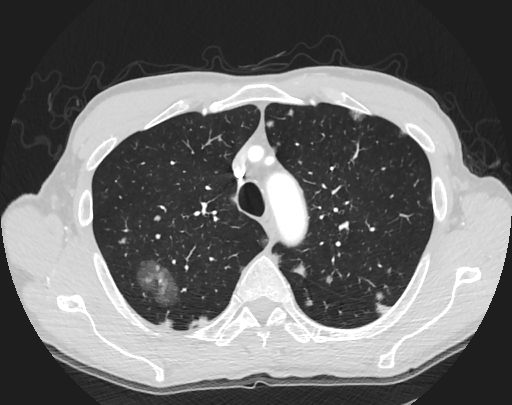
CT of the chest, series of six axial images, cranial to caudal, lung window (level -450, width 1500 HU).
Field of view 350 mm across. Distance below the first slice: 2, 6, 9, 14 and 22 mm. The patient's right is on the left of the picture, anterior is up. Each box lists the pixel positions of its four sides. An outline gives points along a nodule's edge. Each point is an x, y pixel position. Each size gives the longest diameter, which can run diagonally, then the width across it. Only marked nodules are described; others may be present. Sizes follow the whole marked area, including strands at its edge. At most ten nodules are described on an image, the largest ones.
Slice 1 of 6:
Numerous pulmonary lesions are seen on this slice. (1) Part-solid mass, 35 by 22 mm, in the upper zone of the right lung, posterior, within left=138, top=262, right=177, bottom=306. (2) Nodule, 11 by 8 mm, in the upper zone of the right lung, posterior, within left=159, top=319, right=174, bottom=329. (3) Nodule, 16 by 7 mm, in the upper zone of the right lung, posterior, within left=188, top=316, right=208, bottom=329. (4) Nodule, 6 mm, anterior, within left=267, top=120, right=274, bottom=127. (5) Nodule, 10 by 6 mm, within left=273, top=254, right=280, bottom=267. (6) 12 by 9 mm nodule in the upper zone of the left lung, posteriorly, within left=292, top=261, right=305, bottom=277. (7) 6 mm nodule in the upper zone of the left lung, posterior, within left=304, top=298, right=312, bottom=305. (8) Nodule, 6 mm, in the upper zone of the left lung, posterior, away from the chest wall, within left=327, top=276, right=333, bottom=284. (9) 12 by 7 mm nodule in the left upper lung, anteriorly, within left=349, top=110, right=366, bottom=121. (10) 17 by 12 mm cluster of touching nodules or irregular nodule in the left upper lung, posteriorly, against the costal pleura, within left=375, top=293, right=392, bottom=317.
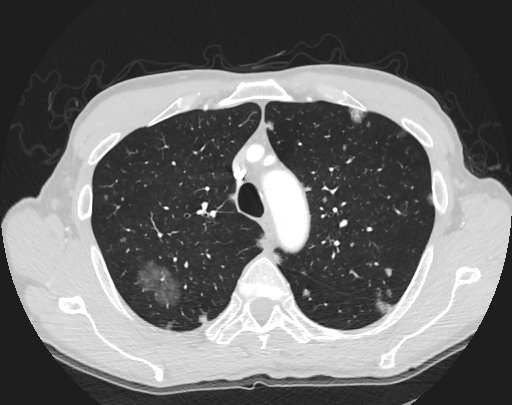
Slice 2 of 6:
Numerous pulmonary nodules are seen on this slice. (1) Nodule, 8 mm, in the upper zone of the right lung, posterior, within left=199, top=314, right=206, bottom=323. (2) Nodule, 6 by 4 mm, in the right upper zone, at (231, 195). (3) 10 by 8 mm nodule, within left=255, top=234, right=266, bottom=247. (4) Nodule, 7 by 4 mm, anteriorly, within left=267, top=122, right=273, bottom=130. (5) Nodule, 9 by 5 mm, within left=274, top=253, right=281, bottom=264. (6) Nodule, 6 by 4 mm, in the left upper lung, posteriorly, within left=303, top=288, right=310, bottom=297. (7) 14 by 10 mm nodule in the left upper zone, anteriorly, against the costal pleura, within left=348, top=108, right=367, bottom=123. (8) Irregular nodule or cluster of touching nodules, 16 by 11 mm, in the left upper zone, posteriorly, abutting the pleura, within left=376, top=291, right=392, bottom=313. (9) 6 mm nodule in the left upper lung, posteriorly, within left=385, top=268, right=393, bottom=277. (10) 11 by 4 mm nodule in the left upper lung, against the costal pleura, within left=428, top=191, right=434, bottom=206.
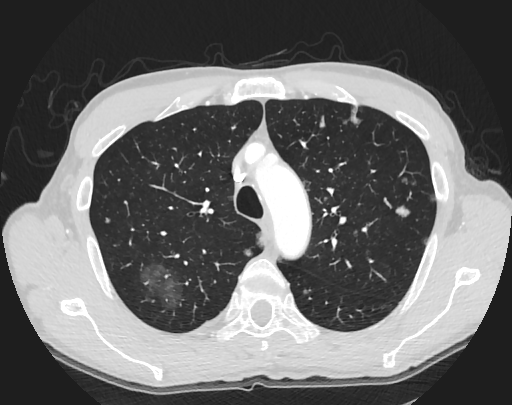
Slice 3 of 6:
At least six nodules are seen on this slice. (1) Nodule, 5 mm, in the right upper lung, subpleural, at (107, 220). (2) 7 mm nodule, within left=244, top=248, right=252, bottom=257. (3) 4 mm nodule in the left upper zone, posteriorly, at (305, 292). (4) Nodule, 9 by 5 mm, in the upper zone of the left lung, anteriorly, at (323, 123). (5) Cluster of touching nodules or irregular nodule, 15 by 11 mm, in the left upper zone, anteriorly, in contact with the chest wall pleura, outline (357, 107) (352, 107) (351, 117) (348, 121) (344, 121) (345, 124) (349, 120) (355, 124) (359, 124) (361, 122) (361, 120) (355, 115). (6) 11 by 8 mm nodule in the upper zone of the left lung, surrounded by aerated lung, within left=395, top=205, right=410, bottom=217.
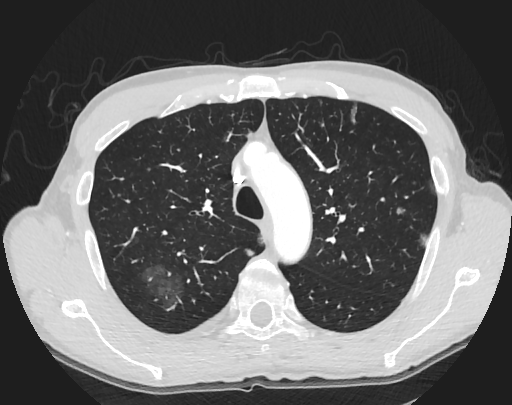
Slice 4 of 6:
This slice shows five pulmonary nodules. (1) 7 by 5 mm nodule, within left=246, top=248, right=254, bottom=256. (2) 4 mm nodule in the left upper lung, anterior, at (323, 124). (3) Nodule, 13 by 4 mm, in the left upper zone, anterior, at (354, 111). (4) 6 mm nodule in the left upper lung, within left=397, top=208, right=405, bottom=215. (5) 9 by 6 mm nodule in the upper zone of the left lung, within left=419, top=235, right=428, bottom=247.
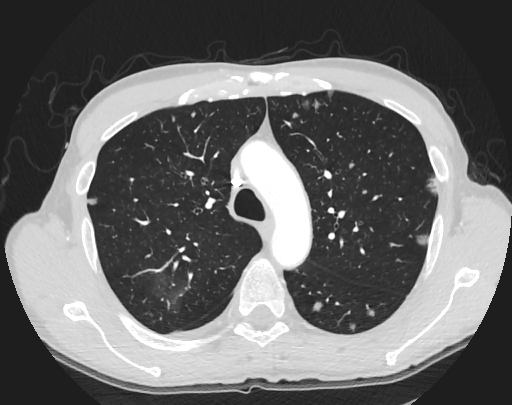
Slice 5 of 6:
This slice shows at least ten nodules. (1) 7 mm nodule in the right upper lung, within left=88, top=197, right=97, bottom=205. (2) Nodule, 5 by 3 mm, in the right upper zone, anterior, close to the pleura, at (193, 114). (3) Nodule, 5 mm, in the left upper lung, anteriorly, at (296, 115). (4) Nodule, 5 mm, in the upper zone of the left lung, anterior, within left=303, top=100, right=309, bottom=105. (5) Cluster of touching nodules or irregular nodule, 7 by 4 mm, in the upper zone of the left lung, anterior, peripheral, within left=314, top=99, right=320, bottom=109. (6) Nodule, 7 mm, in the left upper zone, posteriorly, within left=313, top=302, right=323, bottom=311. (7) 5 mm nodule in the left upper zone, posterior, at (352, 326). (8) Nodule, 5 mm, in the left upper zone, posteriorly, within left=369, top=310, right=375, bottom=316. (9) 10 by 9 mm nodule in the left upper lung, in contact with the chest wall pleura, within left=416, top=234, right=428, bottom=246. (10) Nodule, 16 by 8 mm, in the left upper lung, abutting the pleura, within left=425, top=174, right=437, bottom=196.
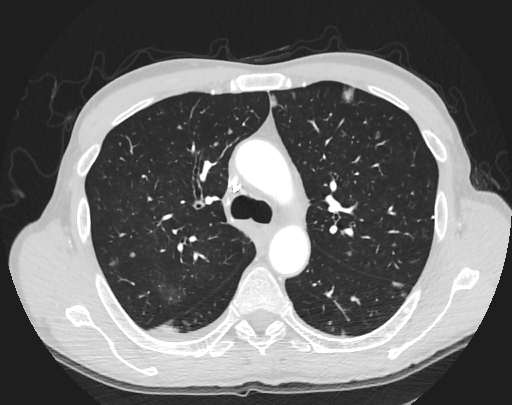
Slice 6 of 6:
This slice shows many nodules. (1) Nodule, 5 by 3 mm, in the upper zone of the right lung, posterior, at (111, 264). (2) 4 mm nodule in the right upper zone, away from the chest wall, within left=129, top=253, right=135, bottom=258. (3) Solid nodule, 22 by 10 mm, in the right lung, posterior, within left=148, top=320, right=179, bottom=333. (4) 4 mm nodule in the right upper zone, anteriorly, surrounded by aerated lung, at (179, 127). (5) Nodule, 4 mm, in the right upper lung, anteriorly, at (230, 130). (6) Nodule, 10 by 4 mm, anteriorly, subpleural, within left=271, top=93, right=277, bottom=107. (7) 6 by 3 mm nodule in the left lung, posteriorly, at (343, 334). (8) Nodule, 12 by 8 mm, in the left upper lung, anteriorly, abutting the pleura, within left=343, top=87, right=355, bottom=103. (9) Nodule, 9 by 5 mm, in the left lung, posterior, close to the pleura, within left=392, top=282, right=404, bottom=288. (10) 4 mm nodule in the left lung, posterior, at (404, 294).
Summary: Multiple pulmonary lesions in both lungs.